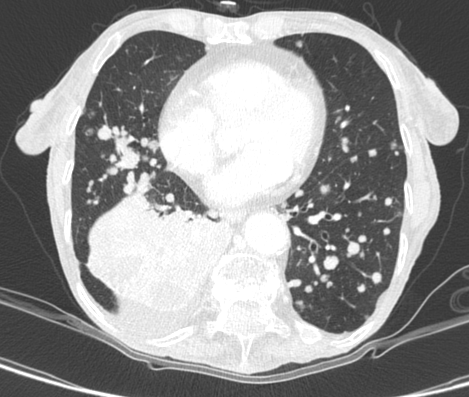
CT of the chest, contrast-enhanced, transverse slice, lung window (level -600, width 1500 HU).
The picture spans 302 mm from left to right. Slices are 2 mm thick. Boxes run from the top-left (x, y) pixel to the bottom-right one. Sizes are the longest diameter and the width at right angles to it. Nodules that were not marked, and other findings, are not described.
Description: Solid pulmonary nodule in the left lower lobe, posterior, about 0.8 x 0.8 cm. Its bounding box is (348, 242) to (358, 254).